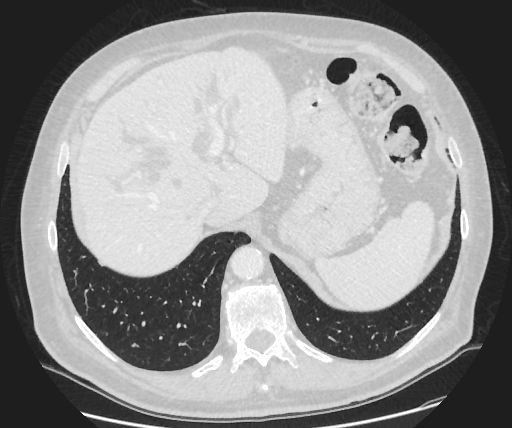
CT of the lungs with intravenous contrast, axial image, lung window settings.
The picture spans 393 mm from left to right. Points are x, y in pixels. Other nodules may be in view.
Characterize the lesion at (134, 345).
Nodule in the right basal zone, posteriorly, about 0.6 x 0.4 cm.
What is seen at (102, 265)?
Nodule in the right basal zone, about 0.6 x 0.3 cm.